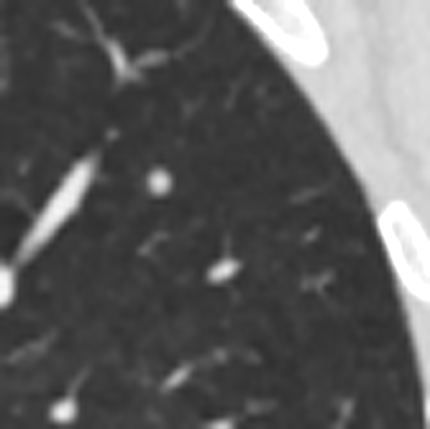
CT of the chest, enlarged coronal reformatted image, lung window.
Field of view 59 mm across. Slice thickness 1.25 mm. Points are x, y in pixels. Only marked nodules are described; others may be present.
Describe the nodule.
A nodule is seen in the lung; it measures about 4 mm on this plane.
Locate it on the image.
Location on the image: (162, 182).